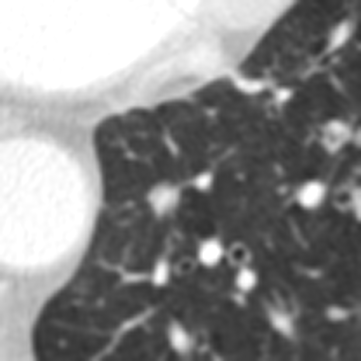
CT of the lungs, magnified axial image, lung window.
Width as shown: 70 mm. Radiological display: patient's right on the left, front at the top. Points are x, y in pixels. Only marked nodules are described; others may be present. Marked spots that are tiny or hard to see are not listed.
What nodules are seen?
At least three nodules are seen on this slice. (1) Solid nodule, 7 mm, at (166, 201). (2) 6 mm nodule, away from the chest wall, at (333, 137). (3) Nodule, 4 mm, away from the chest wall, at (337, 315).